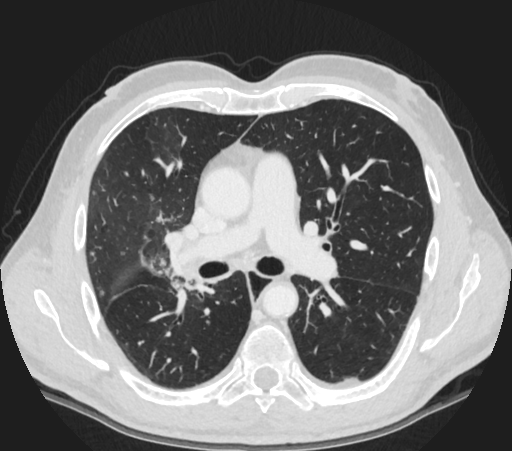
Thoracic CT, axial image at the level of the middle lung zones, lung window (level -450, width 1500 HU).
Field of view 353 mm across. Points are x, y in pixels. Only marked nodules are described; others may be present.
- Findings: Two nodules are seen on this slice. (1) 0.3 x 0.3 cm nodule in the mid zone of the right lung, close to the pleura, at (92, 253). (2) 0.3 x 0.3 cm nodule in the mid zone of the right lung, at (102, 292).